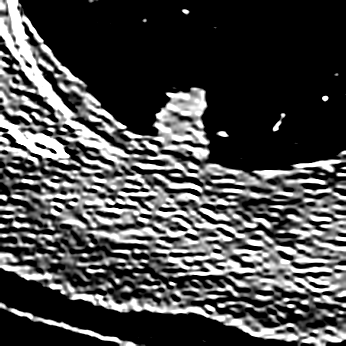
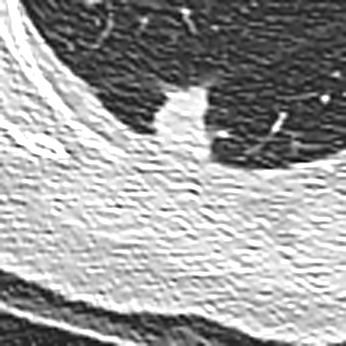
Thoracic CT, one nodule in several planes.
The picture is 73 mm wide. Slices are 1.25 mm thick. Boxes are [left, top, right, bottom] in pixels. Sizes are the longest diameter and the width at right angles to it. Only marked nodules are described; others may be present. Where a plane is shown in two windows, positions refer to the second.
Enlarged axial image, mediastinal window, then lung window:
Solid nodule in the lung, against the costal pleura, about 18 by 15 mm. It is dense throughout, with no ground-glass part. On the soft-tissue window it remains visible, about 120 HU. Its bounding box is [154, 83, 226, 156].
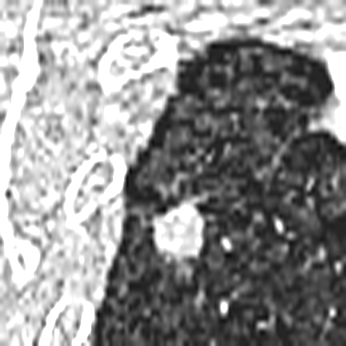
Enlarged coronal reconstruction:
A solid nodule is seen in the lung; it measures about 13 by 12 mm on this plane. Position: [151, 203, 206, 261].
Impression: Solid nodule in the lung. It has a volume of about 1.1 mL and a craniocaudal extent of 12 mm.